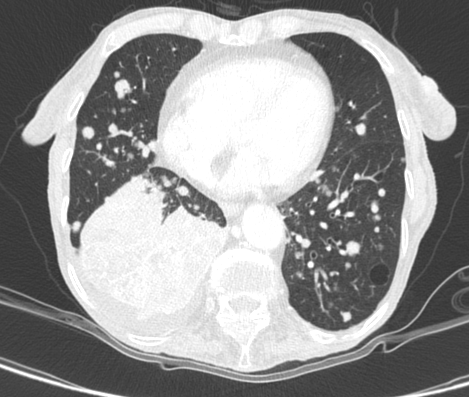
Thoracic CT with intravenous contrast, axial slice, lung window settings.
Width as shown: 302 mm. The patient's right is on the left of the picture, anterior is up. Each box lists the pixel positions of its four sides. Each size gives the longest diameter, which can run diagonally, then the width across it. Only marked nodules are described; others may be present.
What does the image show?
Solid nodule in the left lower lobe, posteriorly, surrounded by aerated lung, about 1.0 x 0.9 cm.
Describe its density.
It is of uniform soft-tissue density and hides the vessels within it.
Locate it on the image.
Its bounding box is left=347, top=242, right=360, bottom=256.